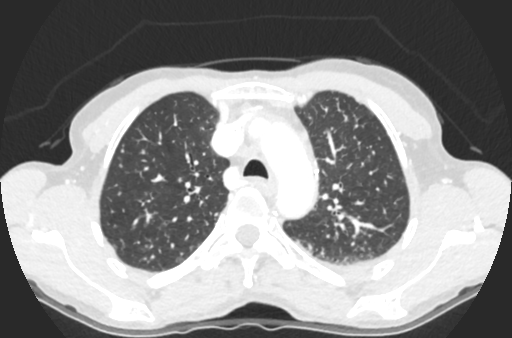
Thoracic CT, axial slice, lung window settings.
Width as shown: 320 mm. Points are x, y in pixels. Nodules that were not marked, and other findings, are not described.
Description: There is a nodule in the right upper lung, subpleural, measuring about 5 by 2 mm. Location on the image: (122, 151).
Summary: Right upper lung: nodule, mean diameter 4 mm.